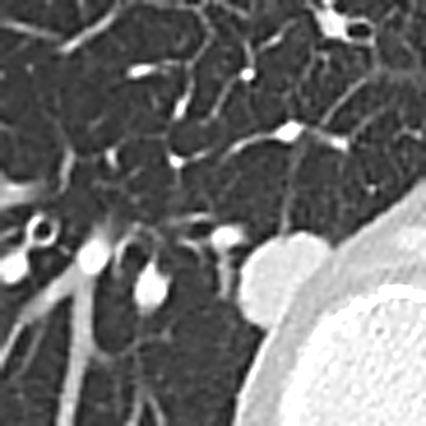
CT of the lungs, targeted axial slice, lung window (level -500, width 1500 HU).
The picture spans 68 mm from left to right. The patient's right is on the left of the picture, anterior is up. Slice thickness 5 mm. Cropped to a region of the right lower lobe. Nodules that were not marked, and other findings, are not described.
Description: This slice shows a pulmonary nodule of about 16 by 12 mm in the right lower lobe.
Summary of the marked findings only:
Right lower lobe: pulmonary nodule, 16 mm.